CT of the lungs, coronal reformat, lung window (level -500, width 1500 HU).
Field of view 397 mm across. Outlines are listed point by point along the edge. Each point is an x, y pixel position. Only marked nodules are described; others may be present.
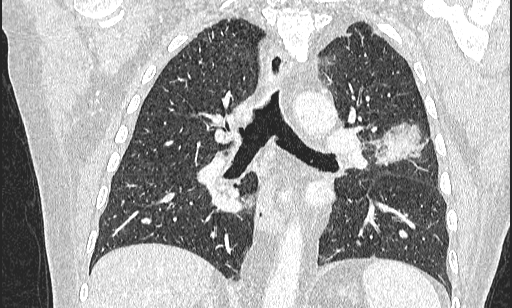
A solid mass is seen in the mid zone of the left lung; it measures about 4.3 x 3.3 cm on this plane. Outline: 416,124 401,121 400,125 387,130 374,150 378,164 388,165 421,155 427,141 425,138 423,142 420,140 423,137 419,135.